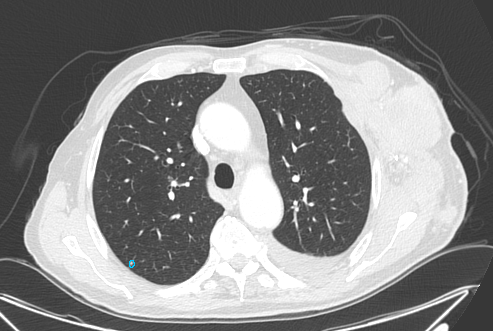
CT of the lungs, axial slice, lung window.
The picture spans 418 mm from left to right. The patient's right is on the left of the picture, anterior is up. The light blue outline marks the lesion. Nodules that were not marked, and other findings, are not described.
This slice shows a nodule of about 5 by 3 mm in the right upper zone, posterior, subpleural.